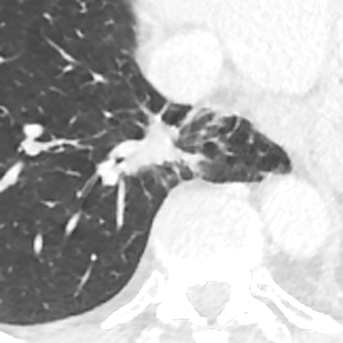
CT of the lungs, series of seven enlarged axial images, cranial to caudal, lung window settings.
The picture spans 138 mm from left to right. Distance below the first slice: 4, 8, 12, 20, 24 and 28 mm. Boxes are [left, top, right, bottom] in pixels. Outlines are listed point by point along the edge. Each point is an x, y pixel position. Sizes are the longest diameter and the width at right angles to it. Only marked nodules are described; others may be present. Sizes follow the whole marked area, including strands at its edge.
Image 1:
This slice shows a solid mass of about 3.5 x 2.1 cm in the lung. Position: [112, 125, 198, 173].
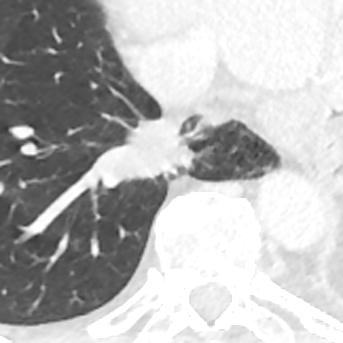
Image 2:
Solid mass in the lung, about 4.3 x 2.5 cm. It is dense throughout, with no ground-glass part. It lies within [97, 116, 196, 183].
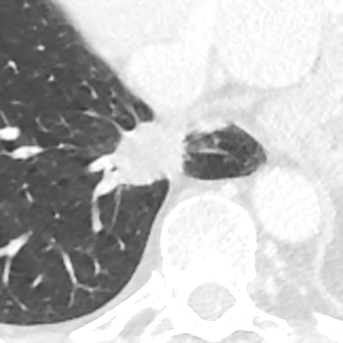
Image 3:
This slice shows a solid mass of about 4.3 x 2.9 cm in the lung. Its bounding box is [104, 112, 187, 185].
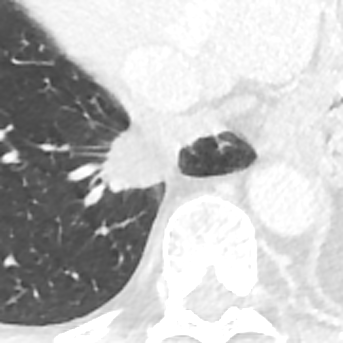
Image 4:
A solid mass is seen in the lung; it measures about 5.2 x 2.6 cm on this slice. Position: [100, 112, 211, 190].
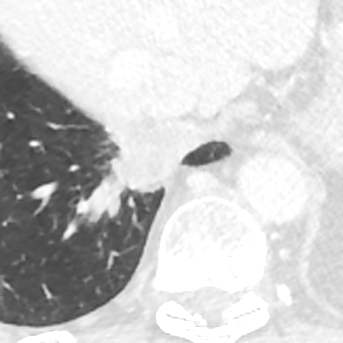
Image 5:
There is an irregular solid mass in the lung, measuring about 5.8 x 3.6 cm. Its bounding box is [90, 116, 209, 219].
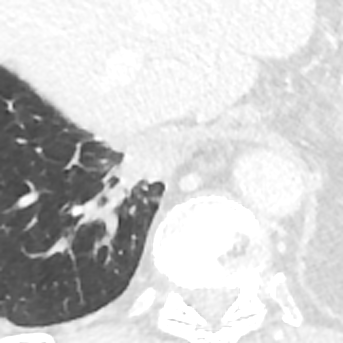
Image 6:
This slice shows an irregular solid mass of about 5.9 x 2.5 cm in the lung. Its outline runs through 191,127 162,125 124,145 111,201 105,207 88,203 81,223 99,221 115,234 113,211 144,181 168,187 194,144.
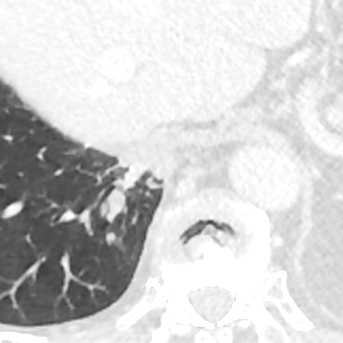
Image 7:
This slice shows a solid mass of about 3.4 x 2.1 cm in the lung. Position: [116, 129, 183, 192].
Summary: Solid mass in the lung, up to 5.9 cm on these images.